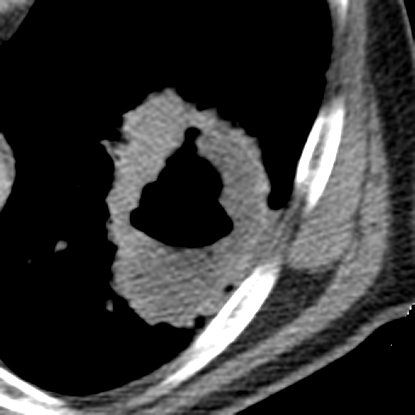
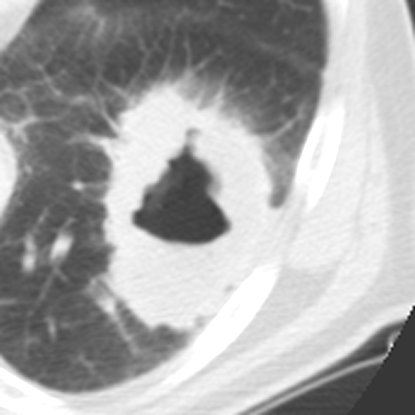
CT of the chest, enlarged axial image, mediastinal window, then lung window.
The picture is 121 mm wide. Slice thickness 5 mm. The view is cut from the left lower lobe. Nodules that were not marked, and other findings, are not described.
This slice shows a cavitating mass of about 76 by 57 mm in the left lower lobe, in contact with the chest wall pleura. It contains an air-filled cavity.